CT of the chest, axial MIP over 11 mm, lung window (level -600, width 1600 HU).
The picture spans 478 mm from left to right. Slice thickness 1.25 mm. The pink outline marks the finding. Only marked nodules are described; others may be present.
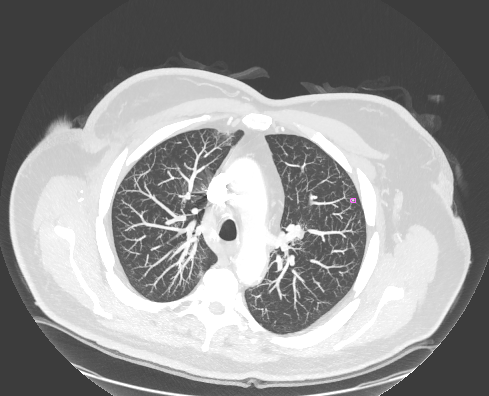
Description: A nodule is seen in the left upper lobe; it measures about 4 mm on this projection.
Impression: Nodule in the left upper lobe, 4 mm in average diameter.